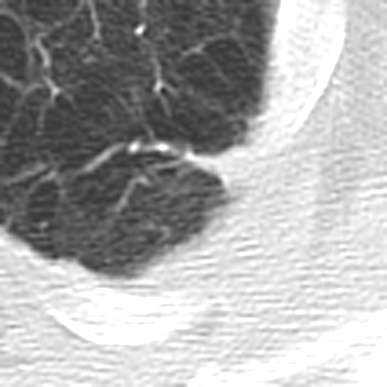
Thoracic CT, targeted axial slice, lung window settings.
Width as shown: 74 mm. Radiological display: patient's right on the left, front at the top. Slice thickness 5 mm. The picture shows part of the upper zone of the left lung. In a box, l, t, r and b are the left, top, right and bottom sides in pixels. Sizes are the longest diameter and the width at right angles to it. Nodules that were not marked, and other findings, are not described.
There is a solid lung nodule in the left upper zone, measuring about 9 x 5 mm. Its bounding box is l=216, t=150, r=247, b=190.